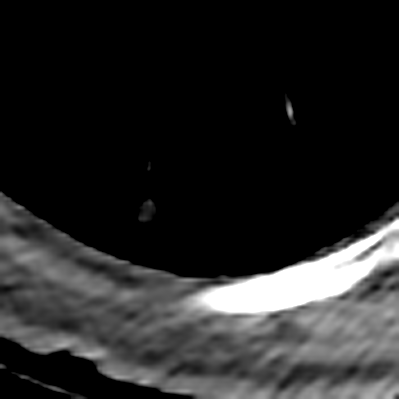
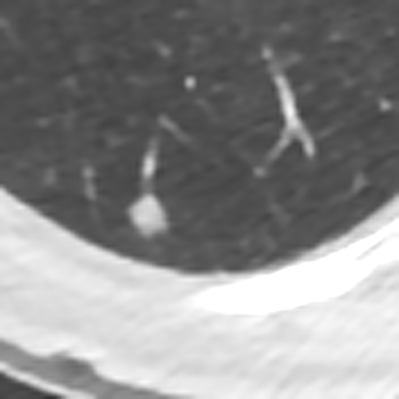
Chest CT, multiplanar views of a nodule.
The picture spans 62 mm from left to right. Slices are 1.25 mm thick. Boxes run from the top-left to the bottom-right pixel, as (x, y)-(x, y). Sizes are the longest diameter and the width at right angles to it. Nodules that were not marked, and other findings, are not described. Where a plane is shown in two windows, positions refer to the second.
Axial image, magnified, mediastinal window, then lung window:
Solid nodule in the lung, close to the pleura, about 6 mm. It lies about 4 mm from the chest wall pleura. Position: (132, 200)-(171, 235).
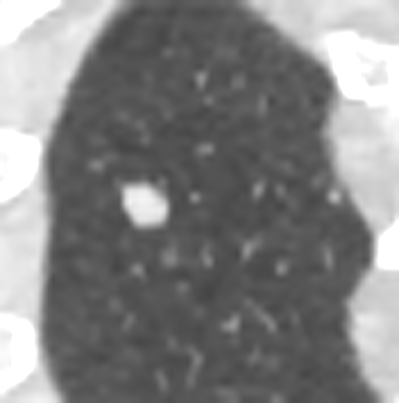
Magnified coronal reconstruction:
There is a solid nodule in the lung, measuring about 8 by 6 mm. Position: (127, 185)-(164, 225).
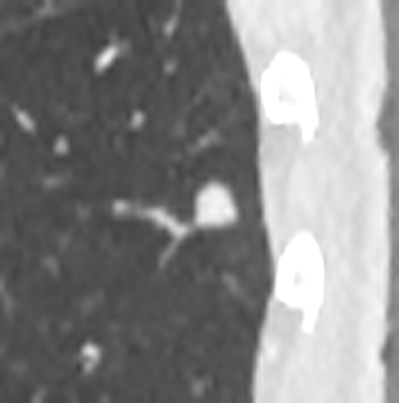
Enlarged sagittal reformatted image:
Solid nodule in the lung, about 7 mm. It lies within (200, 185)-(232, 225).
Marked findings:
Solid nodule in the lung, up to 8 mm on these images.